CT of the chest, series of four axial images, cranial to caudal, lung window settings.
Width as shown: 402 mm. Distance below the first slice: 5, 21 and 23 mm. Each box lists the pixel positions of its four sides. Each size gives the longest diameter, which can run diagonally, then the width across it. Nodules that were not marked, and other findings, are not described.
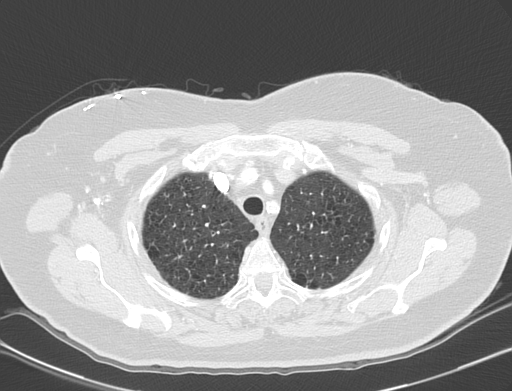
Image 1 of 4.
No nodule is marked on this slice.
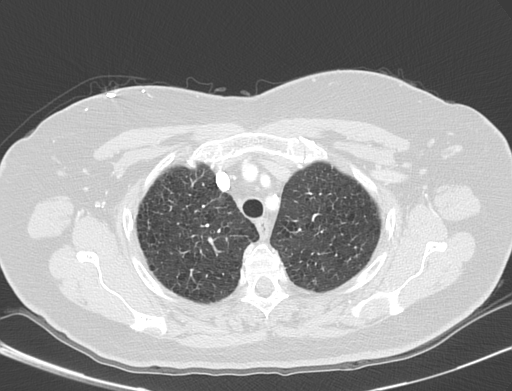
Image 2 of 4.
No nodule is marked on this slice.
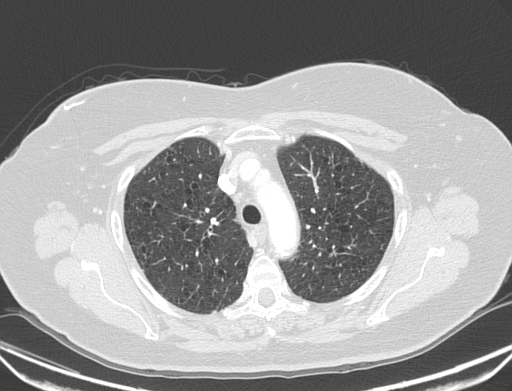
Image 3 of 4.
This slice shows a solid nodule of about 5 by 3 mm in the upper zone of the right lung, posteriorly. This slice passes near its upper edge. Its bounding box is left=211, top=310, right=217, bottom=313.
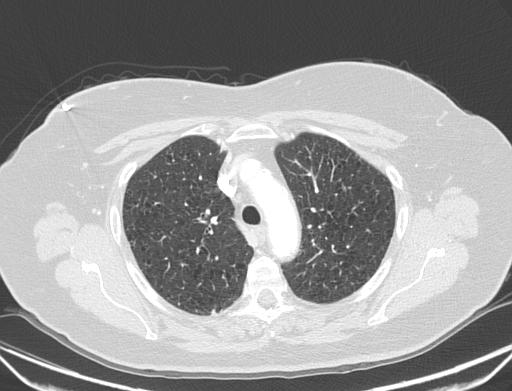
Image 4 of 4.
Solid nodule in the right upper lung, posterior, about 5 mm. It is larger on the slices below. Location on the image: left=210, top=308, right=216, bottom=314.
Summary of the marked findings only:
Nodule in the right upper zone, up to 5 mm on these images.